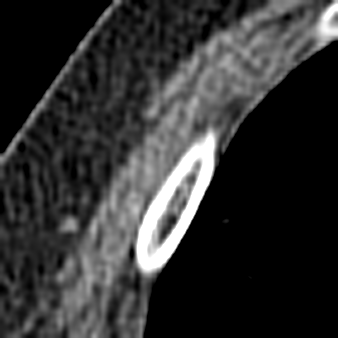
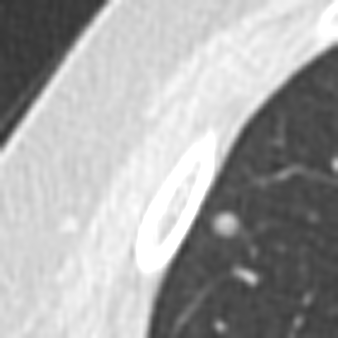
CT of the lungs, multiplanar views of a nodule.
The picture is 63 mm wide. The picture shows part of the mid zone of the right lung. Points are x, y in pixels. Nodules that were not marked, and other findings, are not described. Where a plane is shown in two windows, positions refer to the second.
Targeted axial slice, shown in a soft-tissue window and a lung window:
A nodule is seen in the right mid zone, subpleural; it measures about 0.6 x 0.5 cm on this slice. Location on the image: (228, 224).
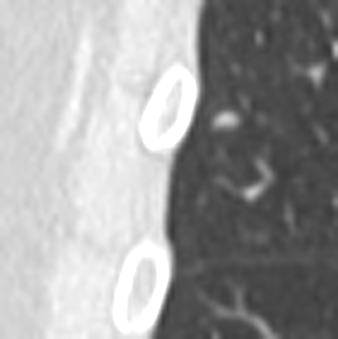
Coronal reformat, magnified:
A nodule is seen in the right mid lung; it measures about 0.5 x 0.4 cm on this plane. It lies at (229, 118).
Summary: Nodule in the right mid zone. It has a volume of about 72 mm³ and a craniocaudal extent of 4 mm.